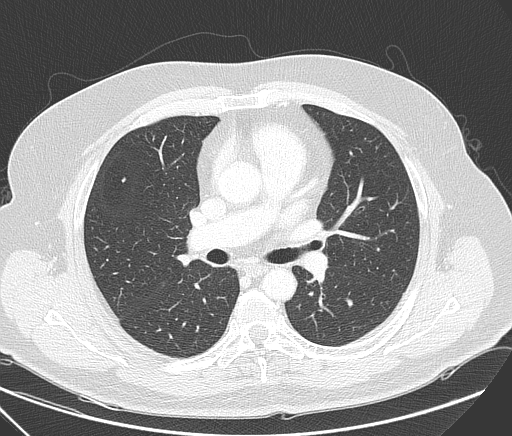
Thoracic CT with intravenous contrast, series of six axial images, cranial to caudal, lung window (level -600, width 1500 HU).
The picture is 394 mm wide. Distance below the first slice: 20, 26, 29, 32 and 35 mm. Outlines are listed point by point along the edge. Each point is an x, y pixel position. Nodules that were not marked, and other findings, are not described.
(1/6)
Nodule in the right mid zone, anterior, away from the chest wall, about 5 mm. Position: (124, 179).
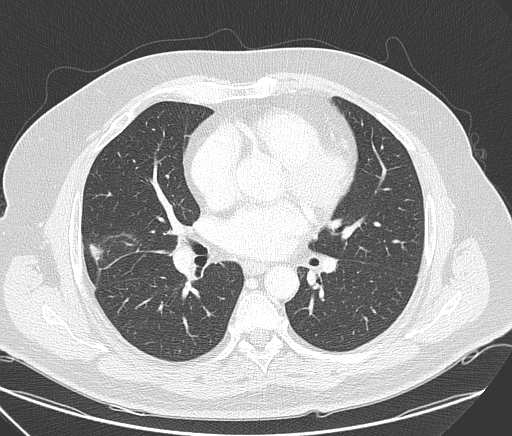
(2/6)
Solid nodule in the right mid zone, about 17 x 10 mm. It is larger on the slices below. Its outline runs through 90,245 89,246 90,252 98,265 98,260 103,250 93,245.
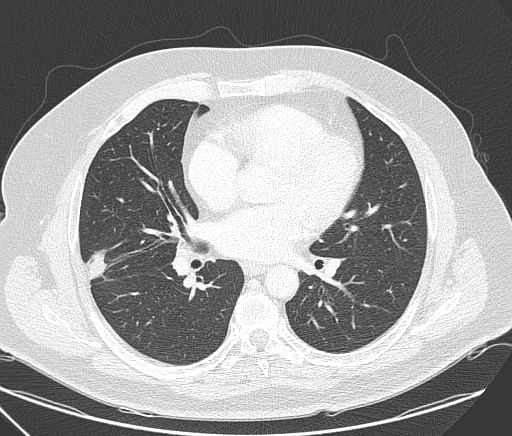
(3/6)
There is a solid nodule in the right mid lung, abutting the pleura, measuring about 26 x 16 mm. Outline: 104,249 96,251 85,265 86,272 90,280 100,278 103,275 107,267 107,264 104,261 107,251.
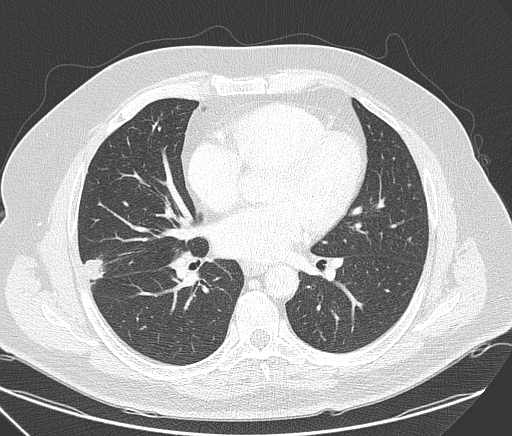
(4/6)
A solid nodule is seen in the right mid zone; it measures about 18 x 17 mm on this slice. Outline: 87,260 84,264 84,269 89,279 96,280 102,278 104,272 101,265 103,262 101,260.
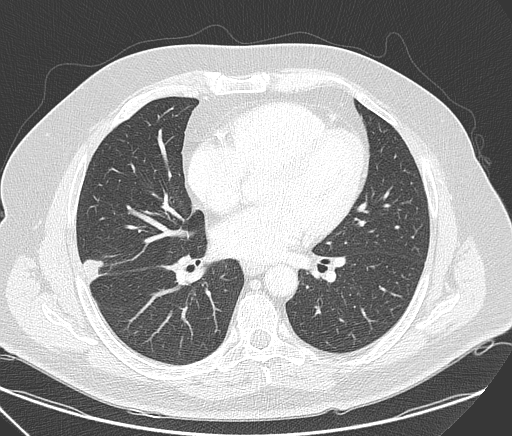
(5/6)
A solid nodule is seen in the right mid lung; it measures about 20 x 15 mm on this slice. Outline: 102,261 88,259 84,263 85,271 90,283 99,276 98,270 104,265.
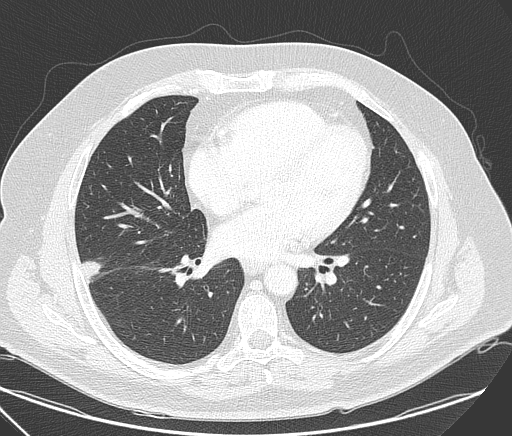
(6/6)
There is a solid nodule in the mid zone of the right lung, measuring about 18 x 16 mm. Its edge follows 92,261 82,262 83,274 88,284 92,278 99,273 100,264.
IMPRESSION: Two nodules are seen on these slices in the right lung.